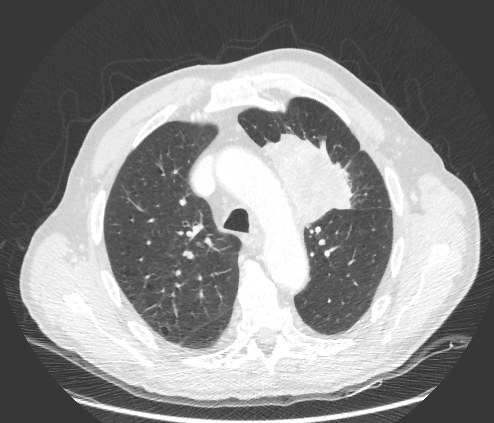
CT of the chest, transverse slice, lung window (level -600, width 1500 HU).
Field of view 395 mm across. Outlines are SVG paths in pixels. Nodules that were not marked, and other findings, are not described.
{"findings": "Solid mass in the left upper lobe, abutting the mediastinal or hilar structures, about 85 x 65 mm.", "appearance": "It is of uniform soft-tissue density and hides the vessels within it.", "position": "Its outline runs through M264 147L302 227L332 209L350 208L352 192L345 173L332 163L322 142L316 149L309 141L281 135L278 143Z.", "impression": "Solid mass in the left upper lobe, 85 mm."}